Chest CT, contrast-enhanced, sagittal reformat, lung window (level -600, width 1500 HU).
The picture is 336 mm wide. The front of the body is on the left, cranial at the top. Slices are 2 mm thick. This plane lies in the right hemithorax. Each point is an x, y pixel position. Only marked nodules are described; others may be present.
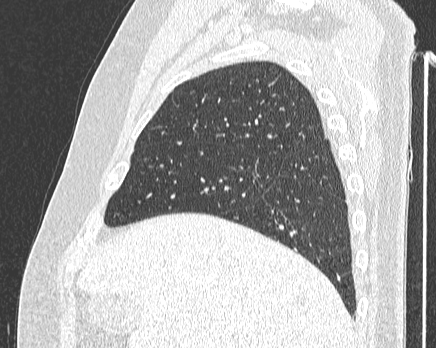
{"findings": "Nodule in the right mid zone, anterior, about 0.4 x 0.3 cm.", "position": "(178, 143)."}